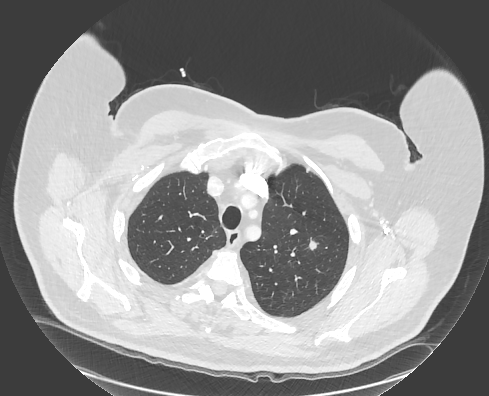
Thoracic CT, axial image, lung window (level -600, width 1600 HU).
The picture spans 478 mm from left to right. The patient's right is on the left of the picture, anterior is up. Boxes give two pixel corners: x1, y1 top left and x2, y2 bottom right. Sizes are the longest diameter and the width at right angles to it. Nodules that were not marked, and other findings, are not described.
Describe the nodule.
A solid nodule is seen in the upper zone of the left lung; it measures about 9 x 7 mm on this slice.
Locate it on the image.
Location on the image: x1=310 y1=241 x2=316 y2=250.